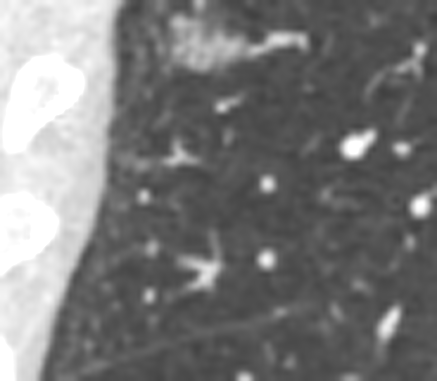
Thoracic CT, enlarged coronal reformatted image, lung window.
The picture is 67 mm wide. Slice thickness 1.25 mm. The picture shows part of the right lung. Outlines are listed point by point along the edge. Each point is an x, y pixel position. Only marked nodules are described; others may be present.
Findings: There is a subsolid nodule in the right lung, measuring about 12 by 9 mm. Most of it is hazy, with vessels visible through it. Its outline runs through 175,22 177,62 188,71 219,71 240,62 246,44 238,33 200,20.